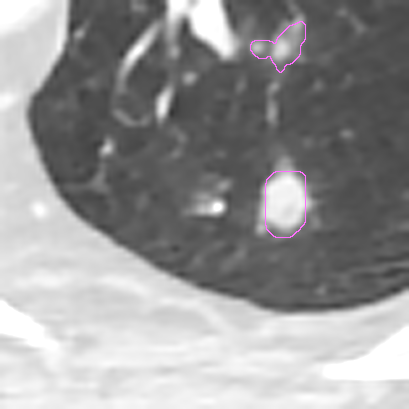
Thoracic CT, magnified axial image, lung window.
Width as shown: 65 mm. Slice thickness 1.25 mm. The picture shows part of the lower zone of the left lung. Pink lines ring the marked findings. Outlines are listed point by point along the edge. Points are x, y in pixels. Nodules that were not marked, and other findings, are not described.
At least two nodules are seen on this slice. (1) 9 by 6 mm cluster of touching nodules or irregular nodule in the left lung, outline 303,25 290,27 275,45 255,42 252,49 259,56 270,54 280,70 297,55. (2) 11 by 8 mm solid nodule in the left lower lung, close to the pleura, outline 276,173 267,184 267,224 274,234 289,235 303,221 303,176.